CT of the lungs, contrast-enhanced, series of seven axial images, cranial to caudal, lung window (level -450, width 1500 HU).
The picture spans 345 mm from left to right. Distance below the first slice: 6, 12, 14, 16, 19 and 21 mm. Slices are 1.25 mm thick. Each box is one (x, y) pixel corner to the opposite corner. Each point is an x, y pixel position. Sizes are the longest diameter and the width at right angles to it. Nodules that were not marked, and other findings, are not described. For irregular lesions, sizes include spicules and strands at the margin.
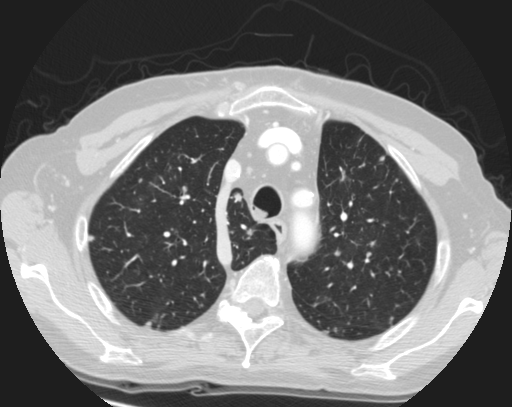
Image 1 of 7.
This slice shows eight pulmonary nodules. (1) 0.6 x 0.5 cm nodule in the right upper lung, against the costal pleura, within (88, 235) to (94, 243). (2) Nodule, 0.4 x 0.2 cm, in the upper zone of the right lung, at (141, 180). (3) 0.5 x 0.4 cm nodule in the right upper lung, posterior, within (145, 321) to (152, 326). (4) Nodule, 0.5 x 0.4 cm, in the right upper lung, surrounded by aerated lung, at (185, 188). (5) 0.6 x 0.5 cm nodule in the right upper zone, abutting the mediastinal or hilar structures, within (234, 193) to (241, 200). (6) Nodule, 0.5 x 0.4 cm, surrounded by aerated lung, at (250, 232). (7) Nodule, 0.5 x 0.4 cm, in the left upper lung, surrounded by aerated lung, within (334, 251) to (340, 256). (8) 0.5 x 0.4 cm nodule in the left upper lung, anterior, subpleural, within (379, 156) to (385, 162).
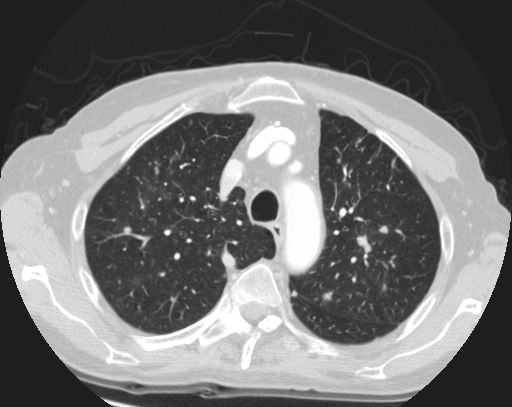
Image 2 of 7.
Five nodules are seen on this slice. (1) Nodule, 0.6 x 0.6 cm, in the right upper lung, away from the chest wall, within (123, 227) to (131, 234). (2) 0.4 x 0.4 cm nodule in the upper zone of the left lung, posterior, at (294, 293). (3) Nodule, 0.6 x 0.5 cm, in the left upper zone, posterior, surrounded by aerated lung, within (324, 293) to (331, 300). (4) Nodule, 0.9 x 0.8 cm, in the left upper lung, surrounded by aerated lung, within (357, 235) to (367, 245). (5) 0.5 x 0.5 cm nodule in the left upper lung, within (381, 226) to (388, 233).
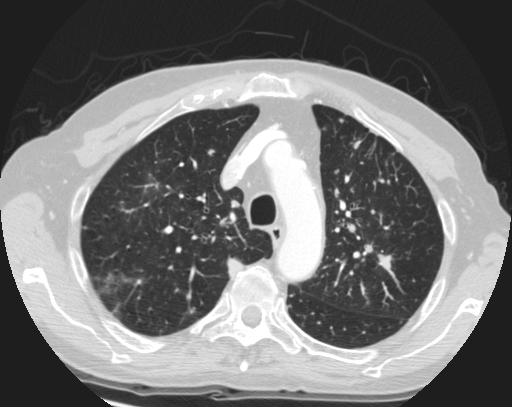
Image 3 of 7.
Six nodules are seen on this slice. (1) Nodule, 0.5 x 0.4 cm, in the right upper zone, anterior, away from the chest wall, within (208, 150) to (215, 155). (2) 0.6 x 0.5 cm nodule in the right upper zone, within (231, 200) to (240, 207). (3) Nodule, 0.5 x 0.3 cm, in the upper zone of the left lung, anterior, surrounded by aerated lung, at (336, 172). (4) Nodule, 0.4 x 0.3 cm, in the left upper zone, anterior, subpleural, at (341, 120). (5) Nodule, 0.4 x 0.3 cm, in the upper zone of the left lung, away from the chest wall, at (374, 212). (6) Nodule, 1.3 x 0.9 cm, in the left upper lung, surrounded by aerated lung, within (377, 254) to (392, 268).
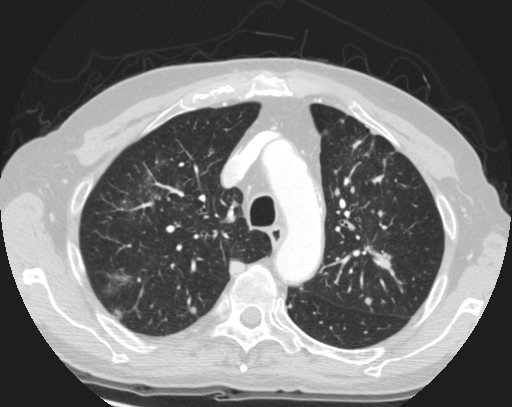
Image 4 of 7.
This slice shows six pulmonary nodules. (1) Nodule, 0.5 x 0.5 cm, in the right upper zone, posterior, within (190, 309) to (196, 315). (2) Nodule, 0.4 x 0.3 cm, in the left upper zone, posterior, against the mediastinum or hilum, at (290, 305). (3) Nodule, 0.6 x 0.4 cm, in the upper zone of the left lung, within (334, 187) to (340, 197). (4) 0.5 x 0.4 cm nodule in the left upper zone, surrounded by aerated lung, at (353, 190). (5) Nodule, 0.6 x 0.5 cm, in the left upper lung, posteriorly, within (365, 298) to (373, 305). (6) 0.5 x 0.4 cm nodule in the upper zone of the left lung, surrounded by aerated lung, at (381, 213).
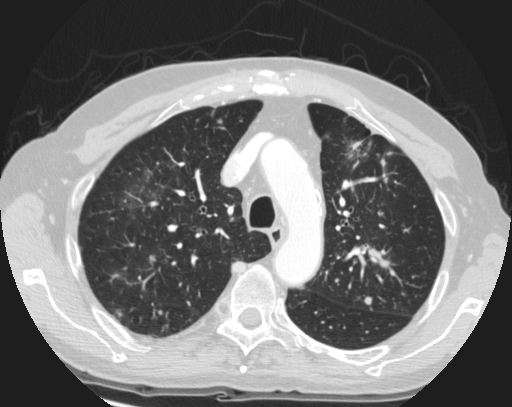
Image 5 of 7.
This slice shows four pulmonary nodules. (1) Nodule, 0.4 x 0.4 cm, in the upper zone of the right lung, posteriorly, at (160, 312). (2) Nodule, 0.4 x 0.3 cm, in the right upper zone, anteriorly, at (220, 121). (3) 0.7 x 0.6 cm nodule in the upper zone of the left lung, posteriorly, surrounded by aerated lung, within (363, 297) to (372, 306). (4) 0.8 x 0.7 cm nodule in the left upper zone, surrounded by aerated lung, within (380, 259) to (391, 267).
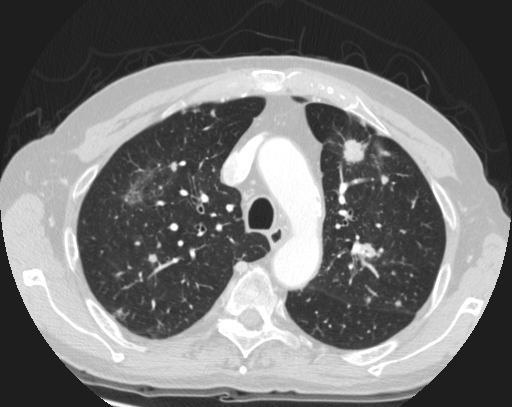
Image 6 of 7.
This slice shows six pulmonary nodules. (1) Nodule, 0.6 x 0.6 cm, in the right upper zone, surrounded by aerated lung, within (149, 254) to (157, 263). (2) Nodule, 0.6 x 0.5 cm, in the right upper zone, anterior, surrounded by aerated lung, within (171, 162) to (177, 171). (3) 2.0 x 1.7 cm solid nodule in the left upper lobe, anterior, within (343, 139) to (369, 163). (4) 0.4 x 0.3 cm nodule in the left upper lung, posteriorly, at (369, 299). (5) Nodule, 0.7 x 0.5 cm, in the left upper zone, surrounded by aerated lung, within (381, 174) to (388, 184). (6) 0.5 x 0.5 cm nodule in the left upper zone, posterior, within (395, 301) to (401, 307).
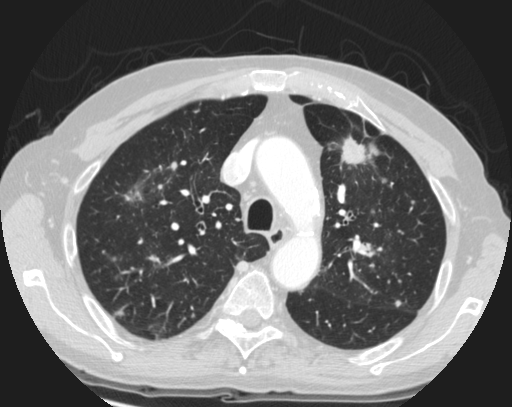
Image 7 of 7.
This slice shows at least six nodules. (1) Nodule, 0.7 x 0.5 cm, in the right upper zone, posterior, within (115, 310) to (124, 316). (2) 0.9 x 0.5 cm nodule in the upper zone of the right lung, away from the chest wall, within (148, 255) to (160, 262). (3) Nodule, 0.6 x 0.5 cm, in the upper zone of the right lung, anterior, surrounded by aerated lung, at (174, 165). (4) Irregular nodule or cluster of touching nodules, 2.8 x 2.1 cm, in the left upper lobe, anteriorly, within (341, 135) to (380, 164). (5) 0.5 x 0.4 cm nodule in the left upper lung, within (382, 178) to (388, 182). (6) Nodule, 0.4 x 0.4 cm, in the left upper zone, posterior, within (396, 300) to (402, 306).
Impression: Multiple pulmonary nodules in both lungs.